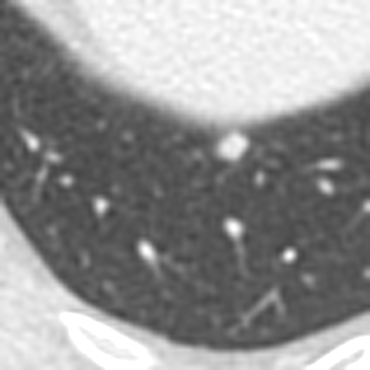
CT of the lungs, enlarged transverse slice, lung window (level -600, width 1600 HU).
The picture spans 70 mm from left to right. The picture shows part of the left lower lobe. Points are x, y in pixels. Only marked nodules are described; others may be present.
Findings: This slice shows a nodule of about 4 mm in the left lower lobe. Location on the image: (235, 149).